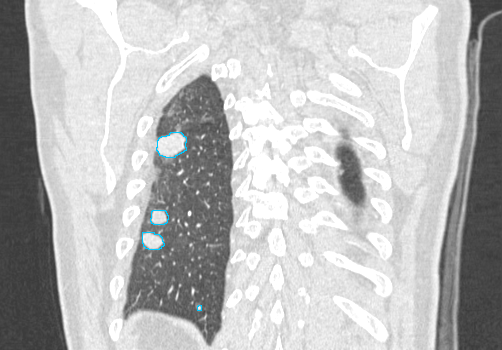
CT of the lungs, coronal reformatted image, lung window (level -600, width 1600 HU).
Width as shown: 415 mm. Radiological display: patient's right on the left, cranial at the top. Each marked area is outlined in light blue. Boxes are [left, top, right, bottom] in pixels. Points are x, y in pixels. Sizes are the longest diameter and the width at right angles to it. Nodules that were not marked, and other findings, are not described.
There are four pulmonary nodules on this plane. (1) 1.9 x 1.4 cm solid nodule in the right lower lobe, within [143, 233, 163, 248]. (2) Solid nodule, 1.4 x 1.3 cm, in the right lower lobe, within [151, 211, 167, 223]. (3) Solid nodule, 2.5 x 1.9 cm, in the right mid zone, within [157, 133, 185, 156]. (4) Nodule, 0.3 x 0.3 cm, in the right lower lung, at (199, 308).